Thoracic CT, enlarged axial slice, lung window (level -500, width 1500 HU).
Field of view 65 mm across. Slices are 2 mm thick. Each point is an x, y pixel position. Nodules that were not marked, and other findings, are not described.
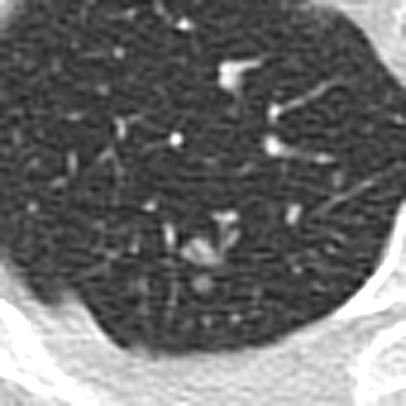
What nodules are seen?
This slice shows two pulmonary nodules. (1) 4 mm nodule, at (203, 289). (2) 5 by 3 mm nodule, at (207, 258).